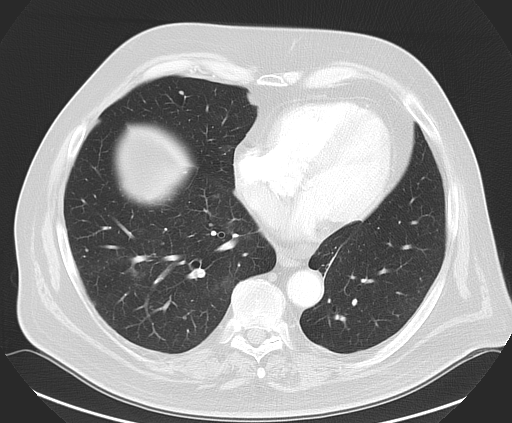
Chest CT with intravenous contrast, axial slice, lung window (level -550, width 1400 HU).
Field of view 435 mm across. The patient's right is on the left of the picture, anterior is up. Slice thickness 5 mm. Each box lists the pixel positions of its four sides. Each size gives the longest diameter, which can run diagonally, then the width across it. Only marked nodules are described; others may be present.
Description: There is a pulmonary nodule in the right lower zone, anterior, measuring about 0.6 x 0.4 cm. Its bounding box is left=178, top=90, right=184, bottom=95.
Impression: Pulmonary nodule in the right lower lung, 0.6 cm.